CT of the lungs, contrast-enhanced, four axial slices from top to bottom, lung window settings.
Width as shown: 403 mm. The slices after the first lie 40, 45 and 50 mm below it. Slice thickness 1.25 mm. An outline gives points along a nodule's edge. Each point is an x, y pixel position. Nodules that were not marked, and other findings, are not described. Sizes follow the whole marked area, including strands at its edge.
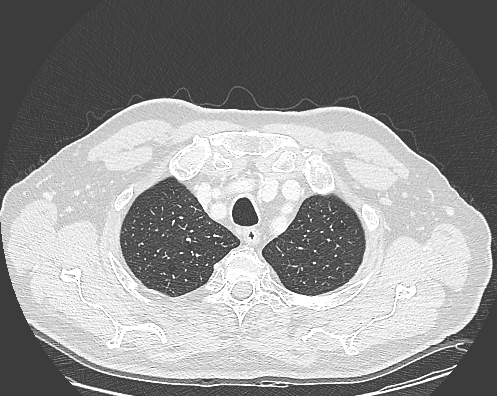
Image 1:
No marked nodule on this slice.
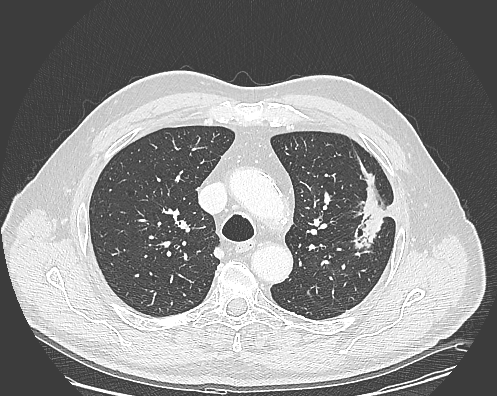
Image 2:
There is a mass in the upper zone of the left lung, measuring about 74 x 36 mm. Its edge follows (359, 159) (368, 187) (353, 241) (358, 249) (368, 249) (383, 219) (394, 220) (393, 204) (385, 204) (374, 174) (368, 173).
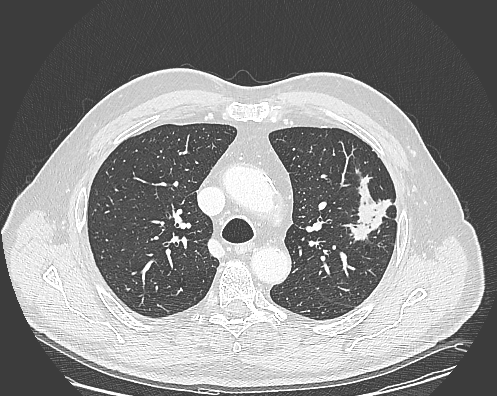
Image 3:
Lobulated or irregular mass in the upper zone of the left lung, about 60 x 42 mm. Outline: (355, 168) (361, 179) (357, 224) (343, 226) (350, 229) (355, 241) (365, 241) (384, 216) (389, 218) (386, 209) (392, 204) (390, 200) (375, 201) (367, 190) (372, 177) (363, 177).
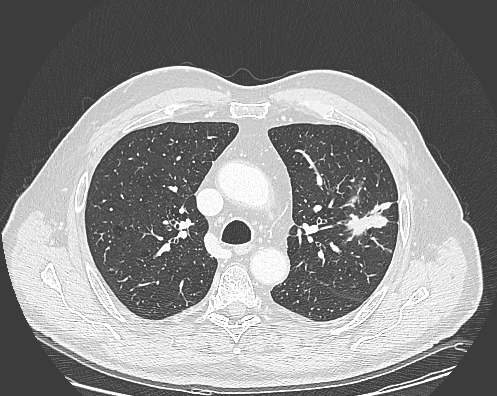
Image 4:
There is a mass in the left upper zone, measuring about 49 x 26 mm. Outline: (393, 203) (376, 205) (368, 217) (359, 219) (350, 214) (351, 219) (344, 223) (345, 231) (352, 230) (346, 241) (352, 241) (366, 229) (385, 226) (389, 220) (382, 213).
Summary: Mass in the left upper lung, up to 74 mm on these images.